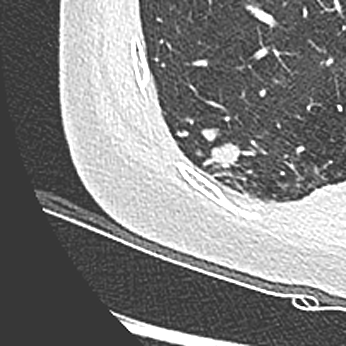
CT of the chest, magnified axial slice, lung window settings.
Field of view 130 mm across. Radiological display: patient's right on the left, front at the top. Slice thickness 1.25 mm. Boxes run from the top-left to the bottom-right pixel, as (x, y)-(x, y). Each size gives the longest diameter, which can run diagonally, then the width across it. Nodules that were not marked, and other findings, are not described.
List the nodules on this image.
This slice shows two pulmonary nodules. (1) Solid nodule, 6 mm, within (204, 127)-(218, 142). (2) 12 x 9 mm solid nodule, within (211, 144)-(240, 169).